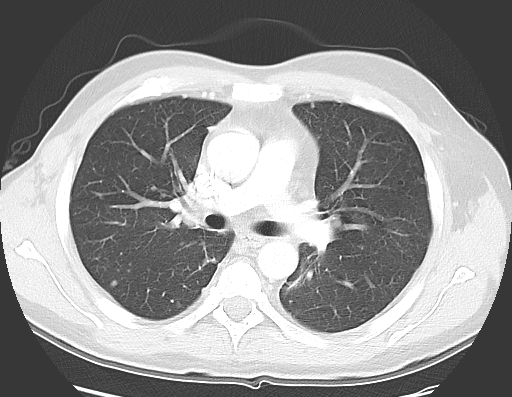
CT of the lungs with intravenous contrast, axial image through the mid lungs, lung window (level -600, width 1500 HU).
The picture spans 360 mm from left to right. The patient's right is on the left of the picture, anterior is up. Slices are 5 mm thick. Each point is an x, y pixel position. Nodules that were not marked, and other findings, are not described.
On this image: Four nodules are seen on this slice. (1) Nodule, 0.5 x 0.4 cm, in the right mid lung, posteriorly, subpleural, at (114, 283). (2) 0.3 x 0.3 cm nodule in the right mid zone, posterior, surrounded by aerated lung, at (128, 271). (3) 0.2 x 0.2 cm nodule in the right mid lung, posteriorly, away from the chest wall, at (130, 263). (4) Nodule, 0.3 x 0.3 cm, in the left mid lung, anteriorly, at (313, 105).
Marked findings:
Four pulmonary nodules in both lungs, the largest 0.5 cm on this slice.